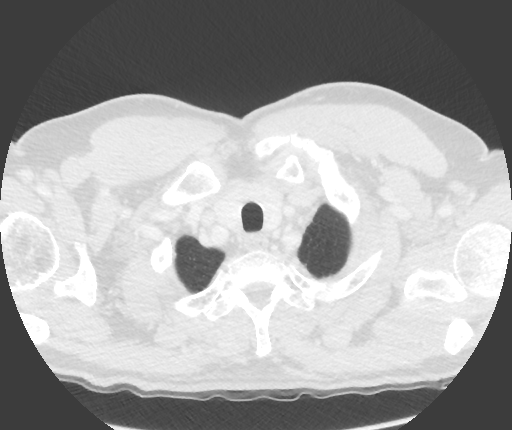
CT of the lungs with intravenous contrast, series of five axial images, cranial to caudal, lung window.
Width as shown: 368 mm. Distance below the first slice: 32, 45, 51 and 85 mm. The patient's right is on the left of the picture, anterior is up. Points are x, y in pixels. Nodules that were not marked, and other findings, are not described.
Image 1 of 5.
No marked nodule on this slice.
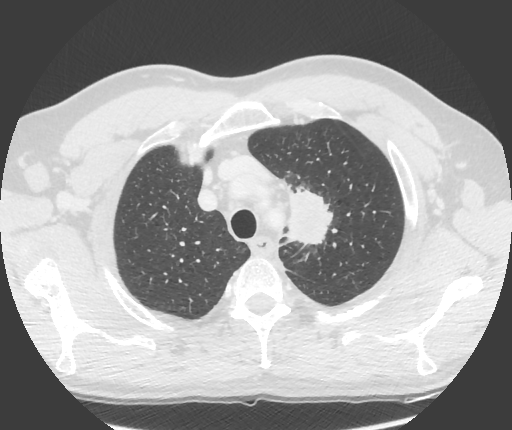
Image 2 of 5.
A lobulated or irregular solid lung mass is seen in the left upper lung, abutting the mediastinal or hilar structures; it measures about 47 x 43 mm on this slice. Location on the image: (308, 223).
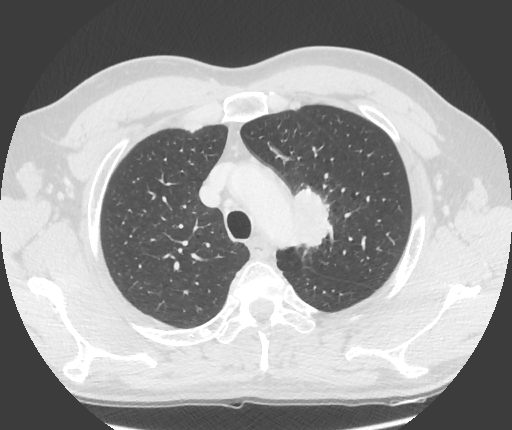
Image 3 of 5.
This slice shows a solid lung mass of about 42 x 26 mm in the upper zone of the left lung, abutting the mediastinal or hilar structures. Position: (311, 216).
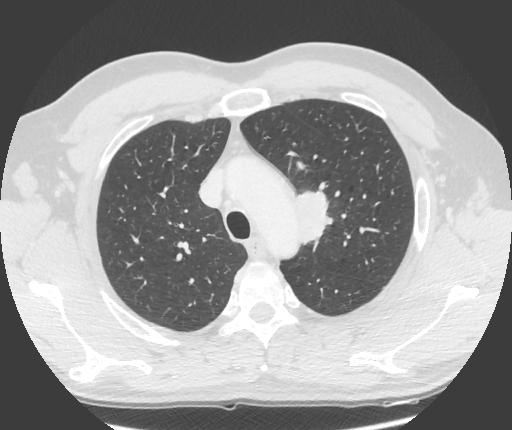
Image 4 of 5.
Solid lung mass in the upper zone of the left lung, about 39 x 31 mm. It lies at (311, 208).
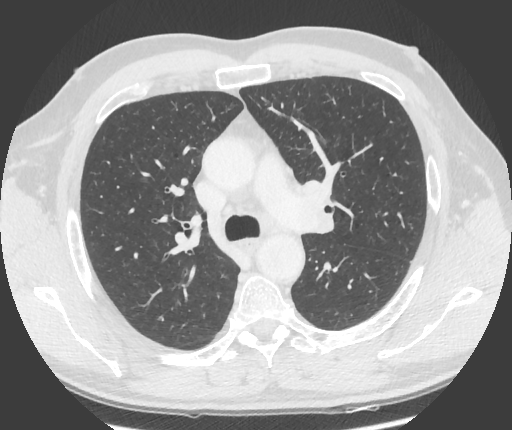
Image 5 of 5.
No nodule is marked on this slice.
Conclusion: Solid lung mass in the upper zone of the left lung, up to 47 mm on these images.